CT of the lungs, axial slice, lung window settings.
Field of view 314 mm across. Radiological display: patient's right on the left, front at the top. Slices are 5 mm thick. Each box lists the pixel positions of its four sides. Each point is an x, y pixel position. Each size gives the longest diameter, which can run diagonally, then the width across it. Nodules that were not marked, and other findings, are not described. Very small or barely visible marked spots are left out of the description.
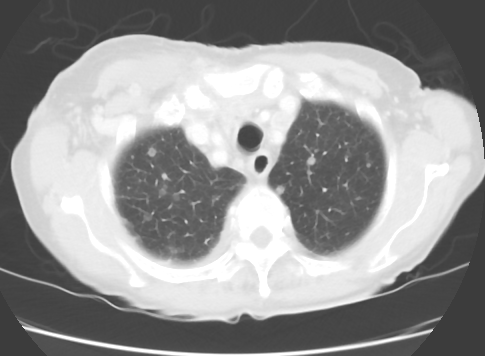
At least nine nodules are seen on this slice. (1) 0.3 x 0.2 cm nodule in the right apical lung, peripheral, at (128, 187). (2) Nodule, 0.3 x 0.3 cm, in the right apical zone, anterior, close to the pleura, at (132, 157). (3) Nodule, 0.3 x 0.2 cm, in the right apical zone, at (138, 170). (4) Nodule, 0.7 x 0.6 cm, in the apical zone of the right lung, anteriorly, close to the pleura, within left=147, top=147, right=156, bottom=157. (5) Nodule, 0.5 x 0.4 cm, in the right apical zone, away from the chest wall, within left=161, top=173, right=167, bottom=179. (6) 0.7 x 0.6 cm nodule in the apical zone of the left lung, against the mediastinum or hilum, within left=276, top=186, right=284, bottom=195. (7) 0.3 x 0.3 cm nodule in the left apical lung, away from the chest wall, at (309, 173). (8) Nodule, 0.6 x 0.5 cm, in the left apical zone, surrounded by aerated lung, within left=307, top=157, right=314, bottom=166. (9) Nodule, 0.4 x 0.3 cm, in the left apical zone, subpleural, at (368, 165).